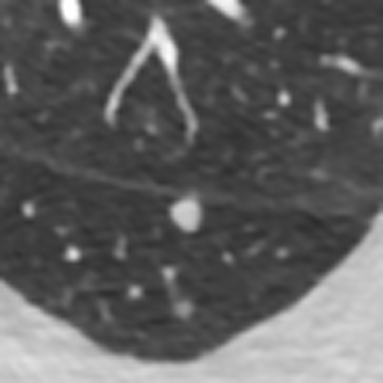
Chest CT, transverse slice, magnified, lung window settings.
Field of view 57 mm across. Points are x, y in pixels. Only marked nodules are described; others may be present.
- Findings: Nodule in the lung, away from the chest wall, about 0.5 x 0.4 cm.
- Position: (188, 217).